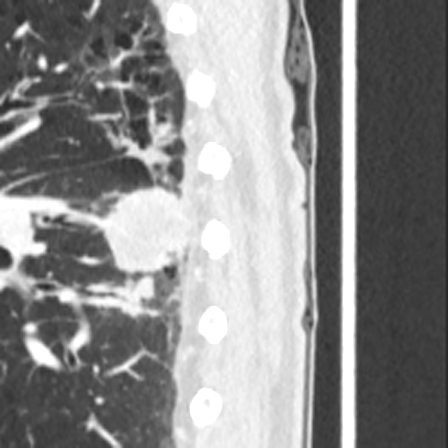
CT of the lungs, magnified sagittal reformatted image, lung window settings.
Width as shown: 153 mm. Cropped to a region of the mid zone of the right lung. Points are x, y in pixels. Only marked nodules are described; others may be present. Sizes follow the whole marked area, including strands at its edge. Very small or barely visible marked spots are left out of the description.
This plane shows at least two lesions. (1) Group of merging nodules or irregular mass, 50 x 34 mm, in the right mid zone, at (152, 228). (2) Irregular nodule or cluster of touching nodules, 22 x 20 mm, in the right mid zone, at (155, 153).